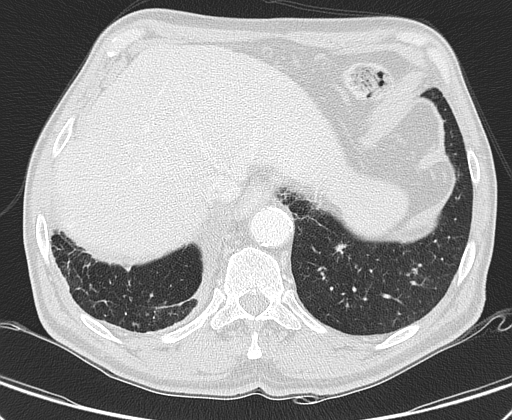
Thoracic CT, an overview slice, then enlarged views.
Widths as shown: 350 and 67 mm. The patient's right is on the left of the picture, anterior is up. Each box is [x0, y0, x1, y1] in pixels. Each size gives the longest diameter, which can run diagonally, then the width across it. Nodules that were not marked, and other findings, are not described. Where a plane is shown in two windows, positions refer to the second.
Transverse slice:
Two nodules are seen on this slice. (1) Solid lung nodule, 9 by 6 mm, in the left lower lobe, within [335, 244, 347, 253]. (2) 6 mm lung nodule in the left lower lobe, posterior, surrounded by aerated lung, within [412, 268, 418, 275].
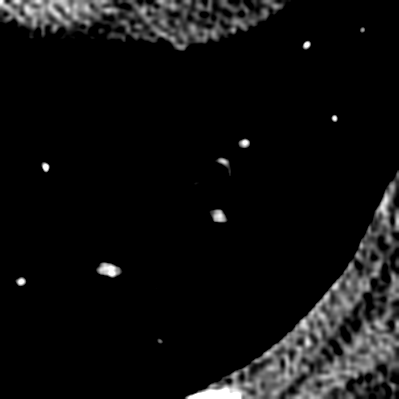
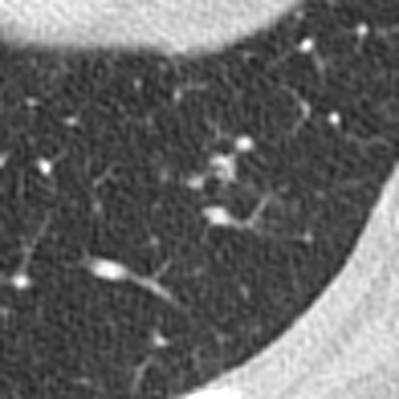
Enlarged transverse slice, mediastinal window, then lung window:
Lung nodule in the left lower lobe, surrounded by aerated lung, about 6 mm. Position: [212, 155, 239, 186].
Impression: Two nodules are seen on these slices in the left lung.